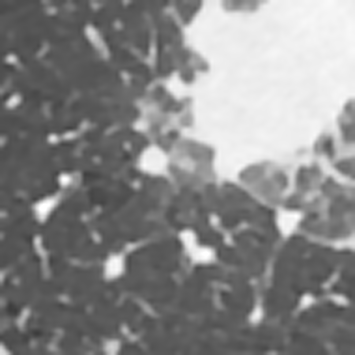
CT of the chest, series of three magnified axial images, cranial to caudal, lung window.
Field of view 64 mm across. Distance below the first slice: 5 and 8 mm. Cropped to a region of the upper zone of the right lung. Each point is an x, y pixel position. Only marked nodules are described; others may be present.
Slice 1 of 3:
There is a solid nodule in the upper zone of the right lung, measuring about 6 mm. It lies at (154, 162).
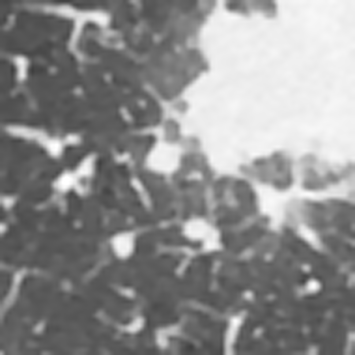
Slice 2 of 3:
This slice shows a solid nodule of about 6 mm in the right upper zone. It is of uniform soft-tissue density and hides the vessels within it. Position: (165, 159).
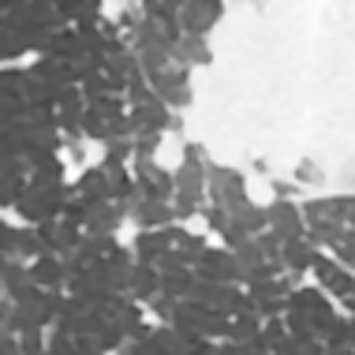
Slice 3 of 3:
An ovoid solid nodule is seen in the right upper lung; it measures about 7 x 5 mm on this slice. Position: (170, 156).
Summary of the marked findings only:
Solid nodule in the right upper lung, up to 7 mm on these images.